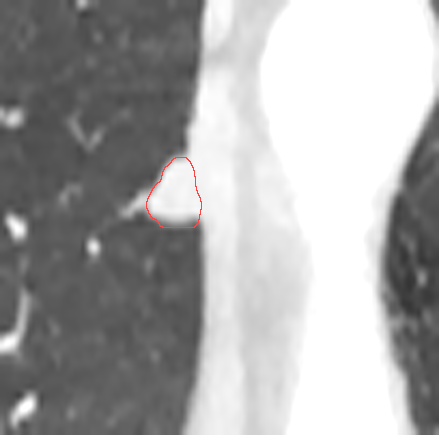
CT of the chest, coronal reconstruction, magnified, lung window.
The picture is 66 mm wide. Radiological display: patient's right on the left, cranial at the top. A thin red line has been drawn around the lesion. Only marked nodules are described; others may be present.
FINDINGS: There is a solid lesion in the lung, measuring about 10 by 8 mm. It is dense throughout, with no ground-glass part.
Conclusion: 10 mm solid lesion in the lung.